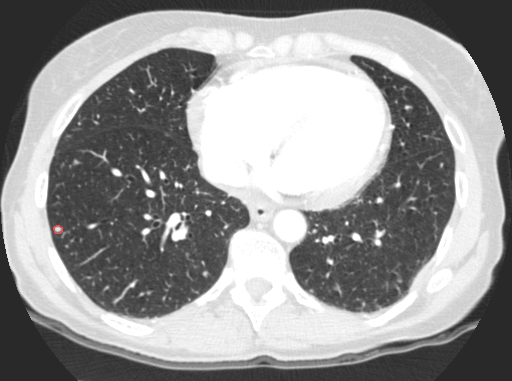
CT of the lungs, contrast-enhanced, transverse slice, lung window.
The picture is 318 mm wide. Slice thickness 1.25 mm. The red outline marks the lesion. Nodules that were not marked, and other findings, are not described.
{"findings": "A nodule is seen in the right lower zone, peripheral; it measures about 5 mm on this slice.", "appearance": "It lies about 2 mm from the chest wall pleura.", "impression": "Lower zone of the right lung: nodule, 4 mm in average diameter."}